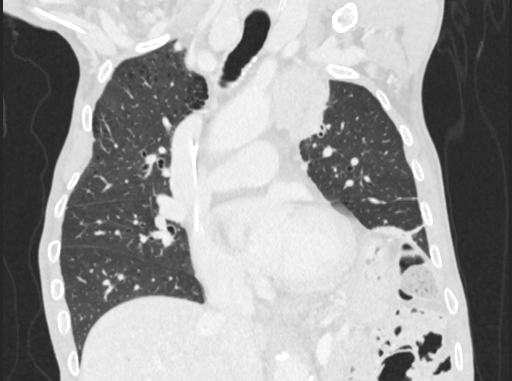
CT of the lungs, contrast-enhanced, coronal reformatted image, lung window (level -500, width 1500 HU).
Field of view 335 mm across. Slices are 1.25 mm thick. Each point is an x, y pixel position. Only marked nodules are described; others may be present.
- Findings: This plane shows a solid mass of about 46 by 37 mm in the left lung.
- Appearance: It is of uniform soft-tissue density and hides the vessels within it.
- Position: It lies at (301, 98).